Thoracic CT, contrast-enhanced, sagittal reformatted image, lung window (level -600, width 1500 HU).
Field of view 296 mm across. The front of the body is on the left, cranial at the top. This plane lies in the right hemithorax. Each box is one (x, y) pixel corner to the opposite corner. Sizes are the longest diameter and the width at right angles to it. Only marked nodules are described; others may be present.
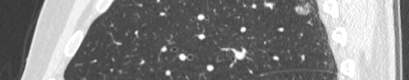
Subsolid lung nodule in the right lung, posteriorly, about 11 x 10 mm. It lies within (296, 4) to (310, 14).